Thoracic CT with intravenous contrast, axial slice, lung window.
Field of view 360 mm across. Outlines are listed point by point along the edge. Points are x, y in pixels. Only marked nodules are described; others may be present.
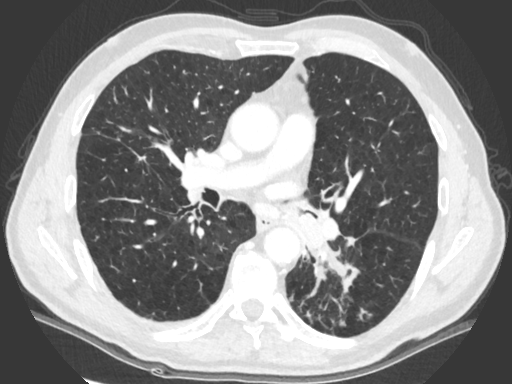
Findings: A solid lesion is seen in the mid zone of the left lung, posterior; it measures about 2.0 x 0.8 cm on this slice. Its edge follows (330, 250) (329, 261) (331, 267) (343, 275) (344, 274) (343, 266) (335, 259) (333, 252).